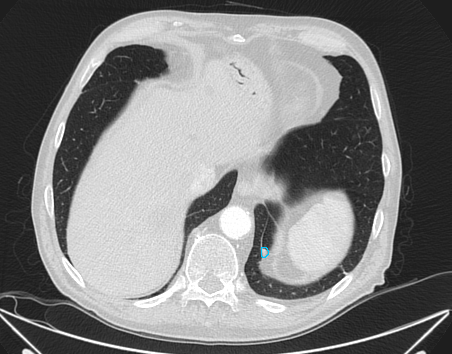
CT of the lungs, axial image, lung window (level -450, width 1500 HU).
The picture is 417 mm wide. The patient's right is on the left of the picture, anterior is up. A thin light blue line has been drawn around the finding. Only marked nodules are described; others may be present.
Findings: This slice shows a pulmonary nodule of about 8 by 6 mm in the lower zone of the left lung, posteriorly.